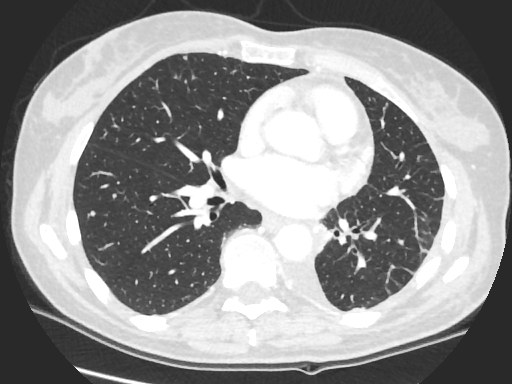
Chest CT with intravenous contrast, axial slice, lung window (level -550, width 1400 HU).
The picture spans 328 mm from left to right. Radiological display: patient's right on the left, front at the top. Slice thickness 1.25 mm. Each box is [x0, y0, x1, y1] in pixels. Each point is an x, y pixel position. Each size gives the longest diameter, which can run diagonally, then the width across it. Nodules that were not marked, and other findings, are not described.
{"findings": "There are two pulmonary nodules on this slice. (1) Nodule, 4 mm, in the right lung, peripheral, within [90, 211, 96, 217]. (2) Nodule, 4 mm, in the right lung, anterior, at (185, 58).", "impression": "Two pulmonary nodules in the right lung, the largest 4 mm on this slice."}